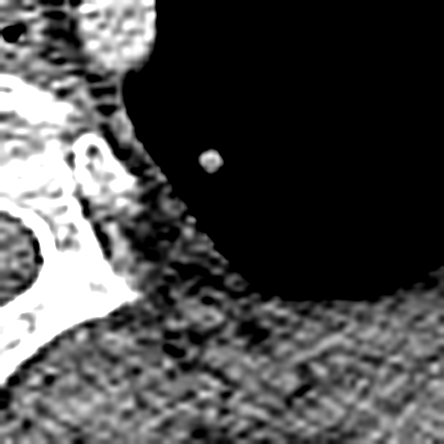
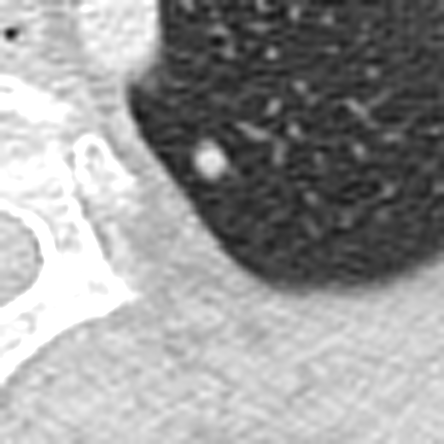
CT of the chest, magnified transverse slice, shown in a soft-tissue window and a lung window.
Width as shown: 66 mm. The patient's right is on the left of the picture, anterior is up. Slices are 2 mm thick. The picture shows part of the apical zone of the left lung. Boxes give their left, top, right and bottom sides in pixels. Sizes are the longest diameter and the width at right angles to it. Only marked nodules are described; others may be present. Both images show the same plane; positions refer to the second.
FINDINGS: There is a nodule in the apical zone of the left lung, measuring about 0.7 x 0.5 cm. It lies within left=199, top=140, right=233, bottom=186.
Summary: Nodule in the apical zone of the left lung, 0.7 cm.